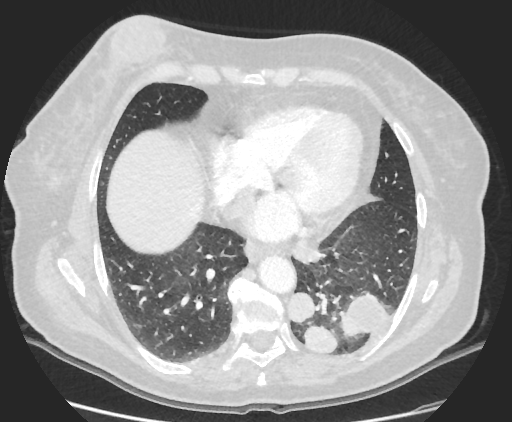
Chest CT with intravenous contrast, whole-chest slice followed by magnified views.
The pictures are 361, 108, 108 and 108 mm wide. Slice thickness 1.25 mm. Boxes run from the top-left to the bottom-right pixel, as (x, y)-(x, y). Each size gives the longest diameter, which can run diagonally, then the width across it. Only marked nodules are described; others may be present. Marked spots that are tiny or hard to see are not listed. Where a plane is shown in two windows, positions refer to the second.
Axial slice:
This slice shows four pulmonary lesions. (1) 24 by 20 mm solid nodule in the left lower lobe, posteriorly, within (289, 292)-(314, 322). (2) Solid nodule, 20 by 19 mm, in the left lower lobe, within (294, 240)-(320, 265). (3) Solid nodule, 25 by 19 mm, in the left lower lobe, posteriorly, within (304, 326)-(337, 354). (4) 34 by 28 mm solid mass in the left lower lobe, posteriorly, within (341, 295)-(387, 336).
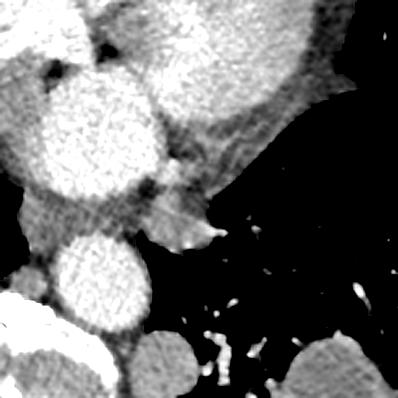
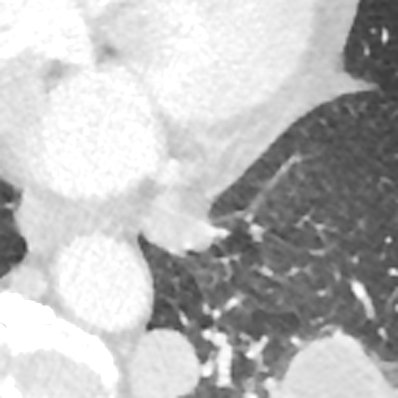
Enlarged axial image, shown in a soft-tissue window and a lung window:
This slice shows a solid nodule of about 20 by 19 mm in the lung. It is of uniform soft-tissue density and hides the vessels within it. On the soft-tissue window it remains visible, about 60 HU. Position: (146, 192)-(215, 259).
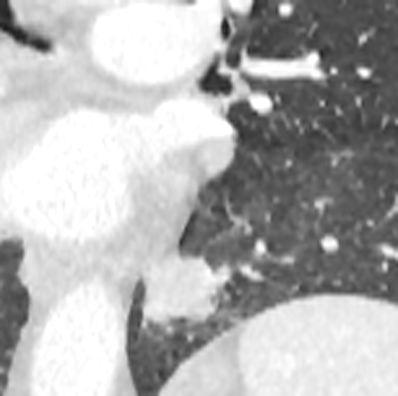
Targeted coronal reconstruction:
Solid nodule in the lung, about 22 by 17 mm. Location on the image: (145, 258)-(215, 317).
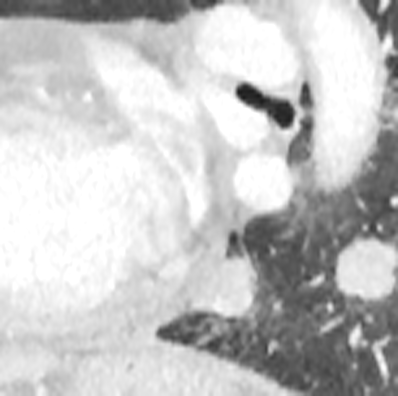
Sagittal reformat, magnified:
An irregularly shaped solid nodule is seen in the lung; it measures about 19 by 17 mm on this plane. Its bounding box is (193, 258)-(255, 317).
Impression: Multiple pulmonary lesions in the left lung.